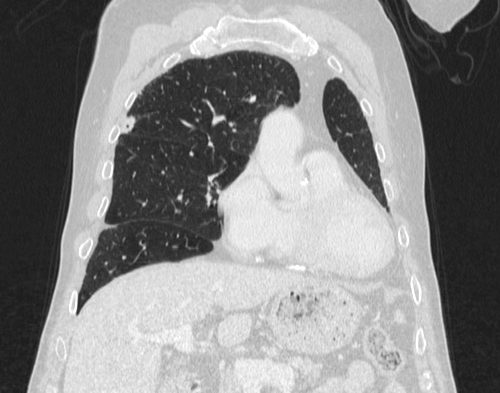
Chest CT with intravenous contrast, coronal reformatted image, lung window.
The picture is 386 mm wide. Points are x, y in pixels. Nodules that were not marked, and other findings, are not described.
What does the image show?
Solid pulmonary nodule in the right upper lobe, about 15 x 9 mm.
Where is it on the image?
Position: (129, 124).